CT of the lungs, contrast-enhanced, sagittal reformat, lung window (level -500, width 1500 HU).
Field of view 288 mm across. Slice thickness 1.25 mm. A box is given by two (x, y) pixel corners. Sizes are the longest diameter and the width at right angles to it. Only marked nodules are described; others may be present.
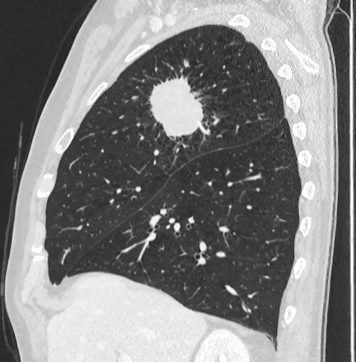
{"findings": "This plane shows a solid mass of about 50 x 45 mm in the upper lung.", "appearance": "It is of uniform soft-tissue density and hides the vessels within it.", "position": "(150, 79)-(202, 136).", "impression": "Solid mass in the upper zone, 50 mm."}